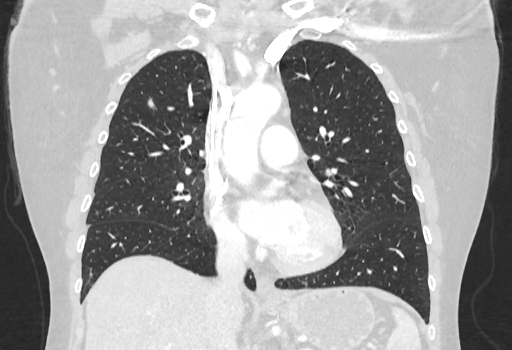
Thoracic CT, coronal reformat, lung window (level -500, width 1500 HU).
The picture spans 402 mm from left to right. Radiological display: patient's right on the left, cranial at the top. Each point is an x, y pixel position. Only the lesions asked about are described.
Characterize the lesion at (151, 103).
Solid nodule in the right upper lobe, about 6 by 4 mm.